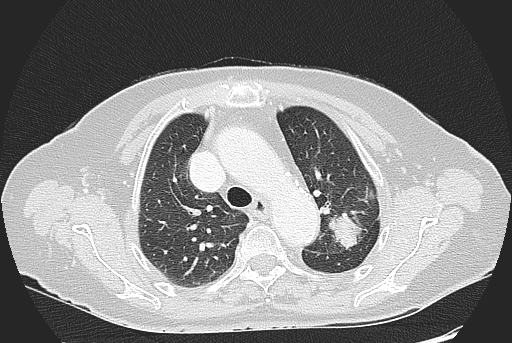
Thoracic CT with intravenous contrast, axial image, lung window.
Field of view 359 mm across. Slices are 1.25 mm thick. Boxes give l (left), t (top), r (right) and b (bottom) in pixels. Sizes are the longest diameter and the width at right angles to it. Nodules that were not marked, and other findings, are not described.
{"findings": "This slice shows a solid mass of about 2.4 x 1.9 cm in the left upper lobe.", "position": "Its bounding box is l=329, t=218, r=362, b=250."}